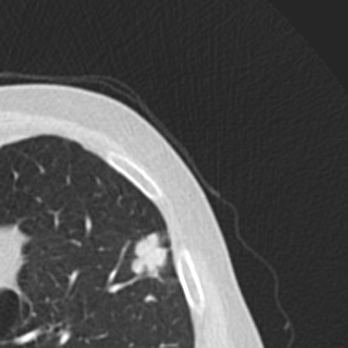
CT of the lungs, series of four magnified axial images, cranial to caudal, lung window.
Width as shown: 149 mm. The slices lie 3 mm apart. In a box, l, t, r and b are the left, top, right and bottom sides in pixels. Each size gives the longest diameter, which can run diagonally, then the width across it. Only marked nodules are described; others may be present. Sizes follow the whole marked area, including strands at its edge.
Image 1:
A solid nodule is seen in the lung; it measures about 1.8 x 1.2 cm on this slice. It lies within l=134, t=235, r=165, b=271.
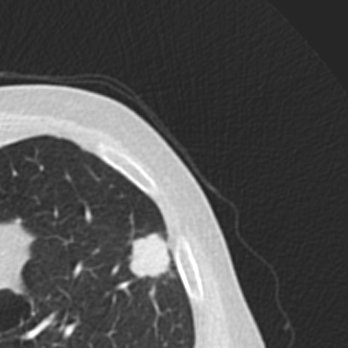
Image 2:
There is a solid nodule in the lung, against the costal pleura, measuring about 1.9 x 1.6 cm. Its bounding box is l=133, t=235, r=168, b=275.
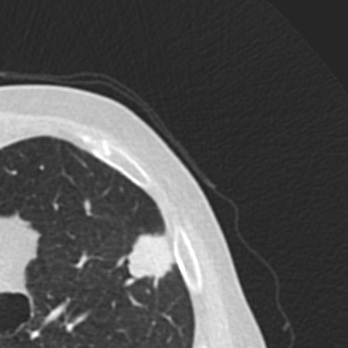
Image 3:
This slice shows a solid nodule of about 2.2 x 1.8 cm in the lung, abutting the pleura. It is dense throughout, with no ground-glass part. It lies within l=129, t=236, r=174, b=276.
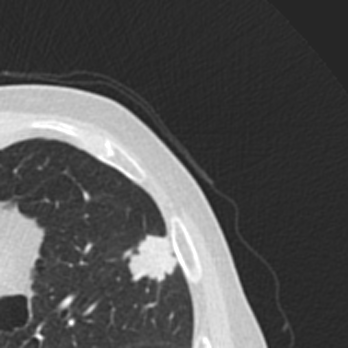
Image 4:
Solid nodule in the lung, abutting the pleura, about 2.4 x 1.7 cm. Position: l=131, t=236, r=176, b=279.
Impression: Solid nodule in the lung, up to 2.4 cm on these images.